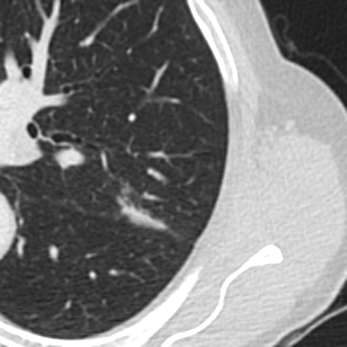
Thoracic CT, targeted axial image, lung window (level -450, width 1500 HU).
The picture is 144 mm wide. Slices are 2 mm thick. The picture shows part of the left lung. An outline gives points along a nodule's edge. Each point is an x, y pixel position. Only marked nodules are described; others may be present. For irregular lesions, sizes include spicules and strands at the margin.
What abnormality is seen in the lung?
There is a cluster of touching nodules or irregular nodule in the left lung, measuring about 25 x 12 mm.
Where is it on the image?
Outline: 118,194 117,201 121,213 131,223 168,227 155,215 134,206 126,199 131,192 129,187.